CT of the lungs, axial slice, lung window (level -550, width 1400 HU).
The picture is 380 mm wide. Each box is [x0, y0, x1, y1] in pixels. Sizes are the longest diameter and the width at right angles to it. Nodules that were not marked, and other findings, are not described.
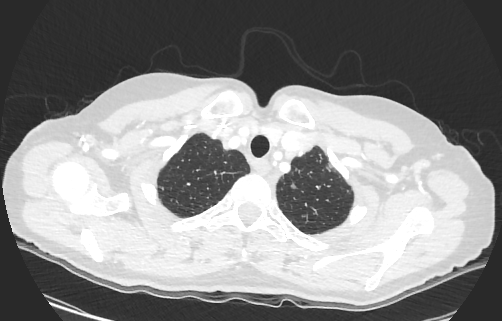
{"findings": "This slice shows a lung nodule of about 5 mm in the left apical zone.", "position": "Its bounding box is [291, 184, 297, 189]."}